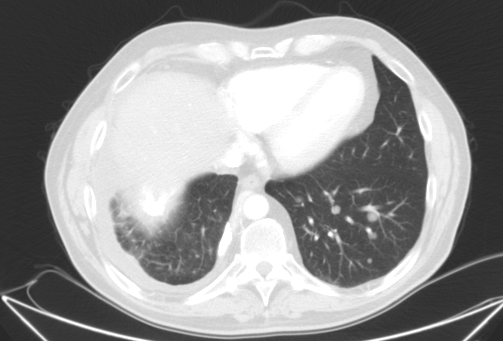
Thoracic CT, contrast-enhanced, series of six axial images, cranial to caudal, lung window.
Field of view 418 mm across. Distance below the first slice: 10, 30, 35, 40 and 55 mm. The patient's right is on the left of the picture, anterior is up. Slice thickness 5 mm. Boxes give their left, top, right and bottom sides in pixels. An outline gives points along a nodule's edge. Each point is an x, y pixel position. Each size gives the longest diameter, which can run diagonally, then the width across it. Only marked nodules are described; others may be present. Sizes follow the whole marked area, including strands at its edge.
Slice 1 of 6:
Five nodules are seen on this slice. (1) 7 mm nodule in the left lower zone, surrounded by aerated lung, within left=295, top=196, right=302, bottom=202. (2) Nodule, 10 by 8 mm, in the left lower lung, surrounded by aerated lung, within left=331, top=205, right=340, bottom=215. (3) 6 mm nodule in the left lower lung, posterior, at (370, 261). (4) Nodule, 10 by 8 mm, in the lower zone of the left lung, surrounded by aerated lung, within left=367, top=211, right=376, bottom=221. (5) 8 mm nodule in the left lower lobe, posterior, within left=368, top=232, right=377, bottom=240.
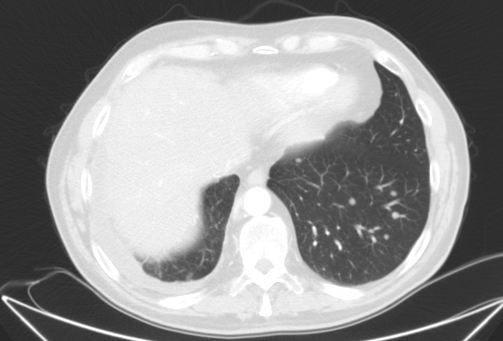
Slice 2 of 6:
There are five pulmonary nodules on this slice. (1) Nodule, 6 by 4 mm, in the left lower lung, within left=296, top=158, right=302, bottom=162. (2) 6 mm nodule in the left lower lung, surrounded by aerated lung, within left=349, top=199, right=355, bottom=204. (3) 5 mm nodule in the left lower zone, posterior, away from the chest wall, at (387, 236). (4) Nodule, 5 mm, in the left lower lung, surrounded by aerated lung, at (393, 193). (5) Nodule, 7 mm, in the lower zone of the left lung, surrounded by aerated lung, within left=392, top=212, right=399, bottom=220.
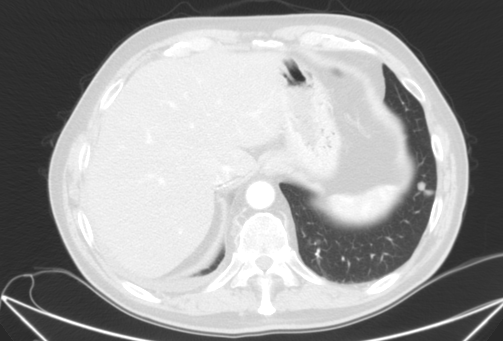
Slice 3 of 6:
This slice shows a cluster of touching nodules or irregular nodule of about 15 by 8 mm in the left lower lung. Its edge follows (419, 183) (418, 185) (419, 190) (423, 191) (426, 196) (431, 196) (433, 194) (433, 190) (426, 190) (425, 189) (425, 183) (424, 182).
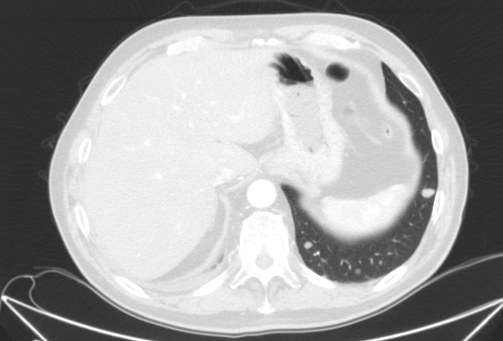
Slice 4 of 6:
There are five pulmonary nodules on this slice. (1) Nodule, 8 by 6 mm, in the left lower zone, posteriorly, close to the pleura, within left=305, top=242, right=313, bottom=248. (2) 5 mm nodule in the left lower zone, posterior, in contact with the chest wall pleura, at (325, 275). (3) Nodule, 7 mm, in the left lower lung, posteriorly, subpleural, within left=353, top=268, right=361, bottom=274. (4) Nodule, 3 mm, in the lower zone of the left lung, anteriorly, subpleural, at (404, 102). (5) 11 by 9 mm nodule in the left lower lung, within left=423, top=189, right=434, bottom=197.
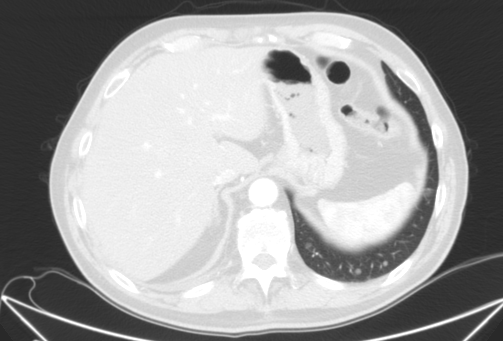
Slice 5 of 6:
There are three pulmonary nodules on this slice. (1) 7 mm nodule in the left lower zone, posteriorly, subpleural, within left=306, top=243, right=313, bottom=249. (2) Nodule, 8 by 6 mm, in the left lower zone, posterior, close to the pleura, within left=354, top=268, right=362, bottom=275. (3) Nodule, 7 mm, in the left lower zone, posteriorly, within left=381, top=259, right=387, bottom=266.
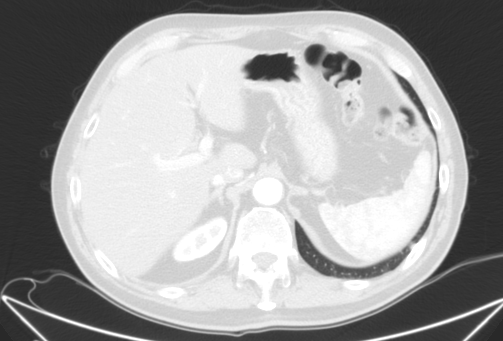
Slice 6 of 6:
This slice shows an oval nodule of about 8 by 5 mm in the lower zone of the left lung, posterior. It lies within left=408, top=241, right=415, bottom=249.
Summary: Multiple pulmonary nodules in the left lung.